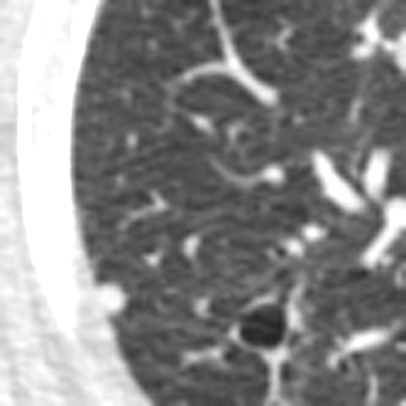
Thoracic CT, enlarged axial slice, lung window (level -550, width 1400 HU).
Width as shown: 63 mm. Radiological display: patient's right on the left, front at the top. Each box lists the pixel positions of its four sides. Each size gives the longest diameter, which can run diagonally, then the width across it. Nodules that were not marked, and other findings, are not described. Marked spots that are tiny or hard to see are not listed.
Nodule in the lung, in contact with the chest wall pleura, about 6 x 4 mm. Its bounding box is left=103, top=284, right=126, bottom=317.